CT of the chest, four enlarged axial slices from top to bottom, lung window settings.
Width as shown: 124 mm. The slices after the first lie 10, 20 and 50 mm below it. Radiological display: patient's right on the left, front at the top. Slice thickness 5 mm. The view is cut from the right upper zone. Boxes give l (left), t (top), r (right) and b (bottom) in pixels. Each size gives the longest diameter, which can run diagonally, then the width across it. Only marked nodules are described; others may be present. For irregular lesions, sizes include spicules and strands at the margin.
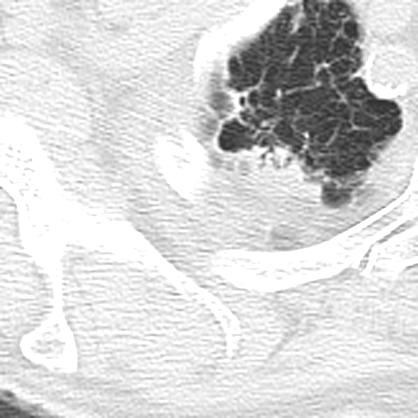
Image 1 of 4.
This slice shows a solid mass of about 24 by 13 mm in the right upper lung. Its bounding box is l=255, t=148, r=323, b=200.
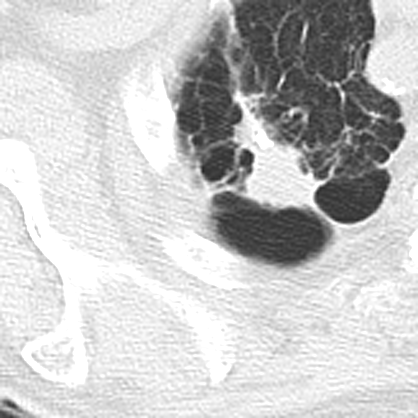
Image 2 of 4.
A solid mass is seen in the right upper zone; it measures about 28 by 21 mm on this slice. Position: l=245, t=145, r=328, b=211.
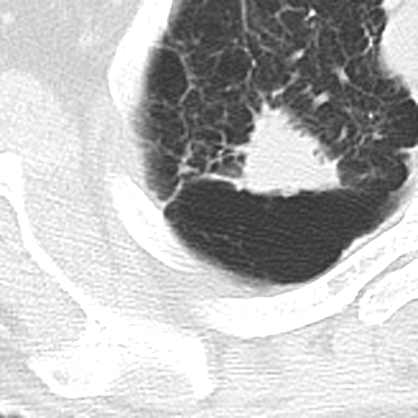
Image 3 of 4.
There is a solid mass in the upper zone of the right lung, away from the chest wall, measuring about 34 by 31 mm. It is dense throughout, with no ground-glass part. Position: l=234, t=102, r=341, b=198.
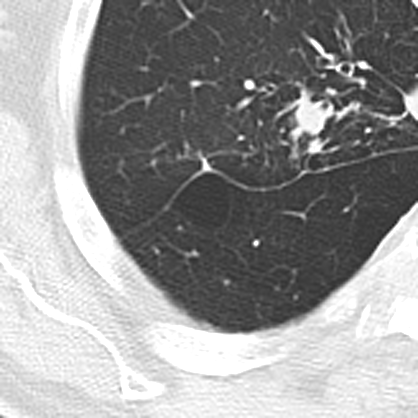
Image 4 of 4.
This slice shows a solid mass of about 17 by 10 mm in the upper zone of the right lung. Location on the image: l=293, t=99, r=327, b=154.
Conclusion: Solid mass in the upper zone of the right lung, up to 34 mm on these images.